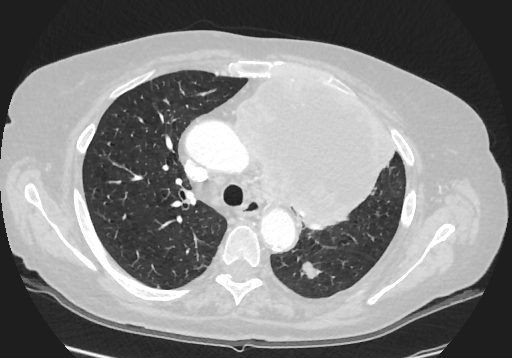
CT of the chest, contrast-enhanced, axial slice, lung window settings.
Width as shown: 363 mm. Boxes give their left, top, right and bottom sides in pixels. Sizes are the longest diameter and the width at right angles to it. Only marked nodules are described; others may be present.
There is a solid nodule in the left lung, posteriorly, measuring about 13 x 9 mm. Position: left=302, top=261, right=317, bottom=278.